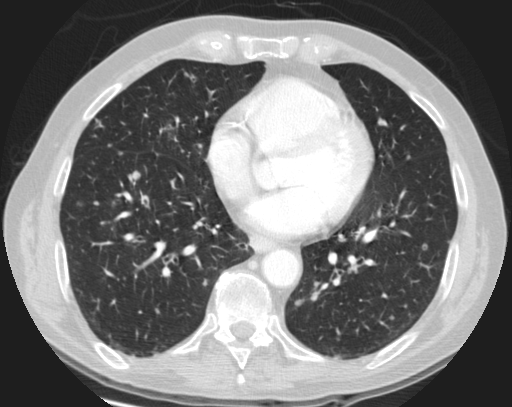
Thoracic CT, transverse slice, lung window (level -450, width 1500 HU).
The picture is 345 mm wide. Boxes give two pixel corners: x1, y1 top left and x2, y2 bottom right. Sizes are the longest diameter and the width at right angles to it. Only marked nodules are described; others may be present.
Findings: This slice shows three pulmonary nodules. (1) 7 mm lung nodule in the right lower zone, surrounded by aerated lung, within x1=132 y1=171 x2=140 y2=180. (2) 6 mm lung nodule in the lower zone of the left lung, posterior, within x1=295 y1=298 x2=303 y2=306. (3) 7 x 5 mm lung nodule in the left lower lung, anteriorly, within x1=377 y1=119 x2=387 y2=126.
Conclusion: Multiple pulmonary nodules in both lungs, up to 7 mm here.